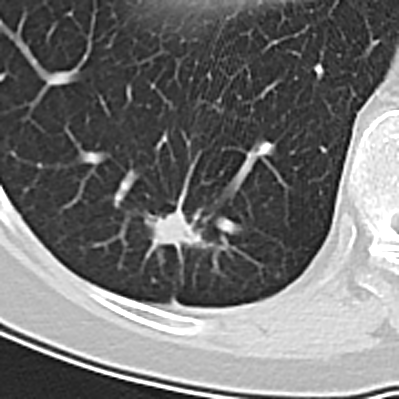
CT of the lungs, series of four enlarged axial images, cranial to caudal, lung window settings.
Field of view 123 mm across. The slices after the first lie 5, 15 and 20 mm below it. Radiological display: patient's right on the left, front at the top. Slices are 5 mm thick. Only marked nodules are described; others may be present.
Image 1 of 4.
A solid nodule is seen in the lung; it measures about 13 by 11 mm on this slice.
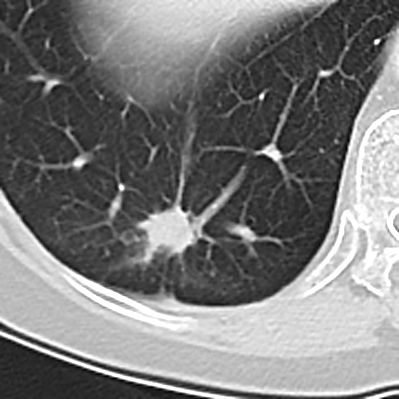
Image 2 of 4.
Solid nodule in the lung, about 17 by 15 mm. It is of uniform soft-tissue density and hides the vessels within it.
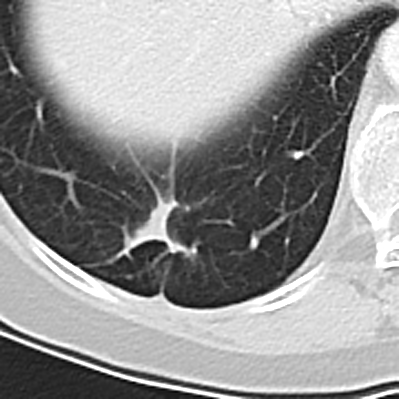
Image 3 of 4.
This slice shows a solid nodule of about 16 by 9 mm in the lung.
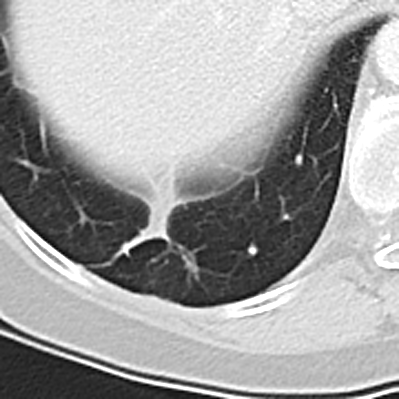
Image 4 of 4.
Solid nodule in the lung, about 14 by 9 mm.
Summary: Solid nodule in the lung, up to 17 mm on these images.